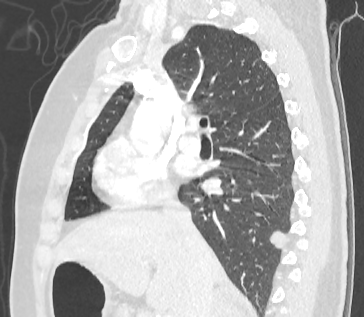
CT of the chest with intravenous contrast, sagittal reformat, lung window settings.
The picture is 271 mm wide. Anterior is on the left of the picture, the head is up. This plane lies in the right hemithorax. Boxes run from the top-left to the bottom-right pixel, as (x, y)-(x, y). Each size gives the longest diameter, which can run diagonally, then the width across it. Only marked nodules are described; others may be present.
- Findings: This plane shows a solid pulmonary nodule of about 1.3 x 1.2 cm in the basal zone of the right lung, posterior.
- Position: Its bounding box is (271, 231)-(286, 247).
- Impression: Solid pulmonary nodule in the right basal lung, 1.3 cm.